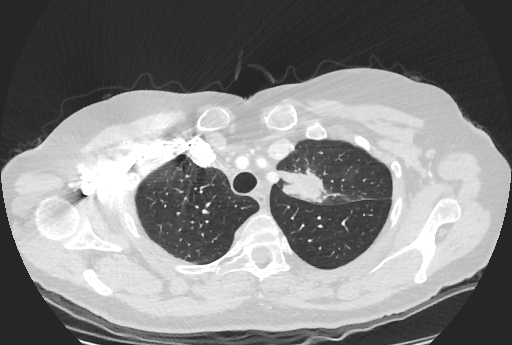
CT of the chest with intravenous contrast, three axial slices from top to bottom, lung window settings.
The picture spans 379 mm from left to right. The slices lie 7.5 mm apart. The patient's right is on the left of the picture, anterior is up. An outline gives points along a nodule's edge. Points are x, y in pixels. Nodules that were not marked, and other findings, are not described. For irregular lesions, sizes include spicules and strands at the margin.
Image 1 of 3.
There is a solid mass in the left lung, measuring about 37 x 24 mm. Its edge follows 279,172 280,177 294,184 283,189 286,194 299,194 302,198 309,197 319,201 316,198 320,195 319,189 322,190 322,182 310,173 306,176.
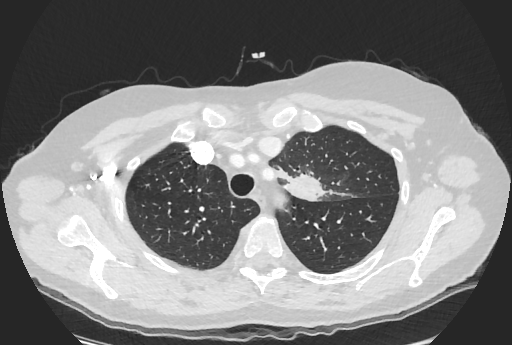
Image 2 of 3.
About 39 x 18 mm here. It is of uniform soft-tissue density and hides the vessels within it. Its outline runs through 277,171 278,177 290,182 286,188 295,196 316,200 316,193 320,196 325,192 315,179 304,175 293,179 281,169.
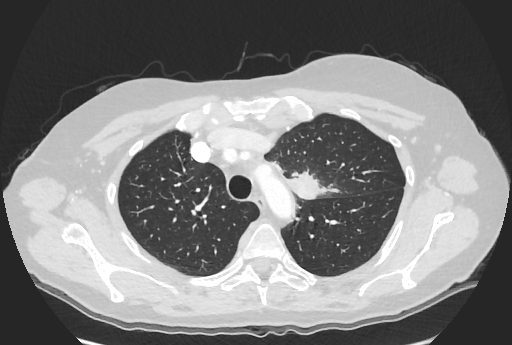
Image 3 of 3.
About 30 x 20 mm here. Outline: 293,174 297,174 299,178 288,179 288,182 300,197 311,199 320,192 326,191 324,188 321,189 318,182 307,172 301,176.
Impression: Solid mass in the left lung, up to 39 mm on these images.